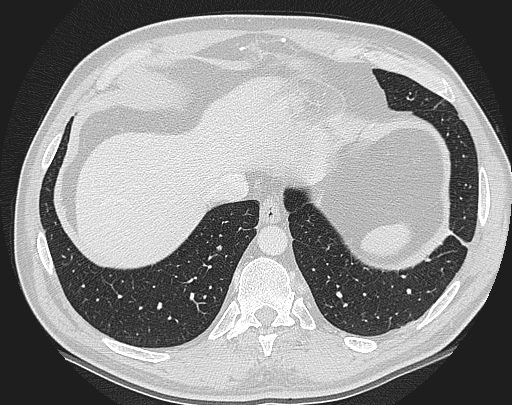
CT of the chest with intravenous contrast, axial image, lung window.
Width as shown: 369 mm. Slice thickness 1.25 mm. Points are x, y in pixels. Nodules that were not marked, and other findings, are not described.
On this image: This slice shows a nodule of about 4 mm in the right basal zone, away from the chest wall. It lies at (219, 248).